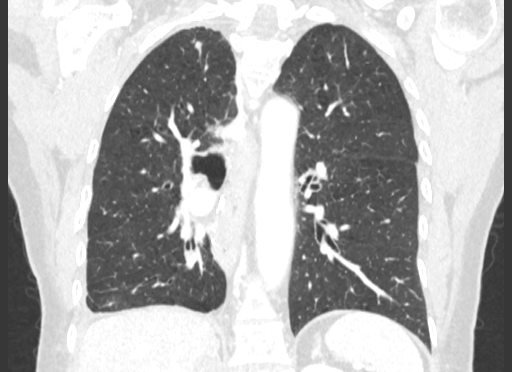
CT of the lungs, coronal reconstruction, lung window (level -600, width 1500 HU).
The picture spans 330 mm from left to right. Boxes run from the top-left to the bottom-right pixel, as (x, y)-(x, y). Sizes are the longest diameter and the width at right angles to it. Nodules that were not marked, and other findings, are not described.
On this image: There is a solid nodule in the right upper lobe, measuring about 5 mm. Location on the image: (195, 42)-(201, 49).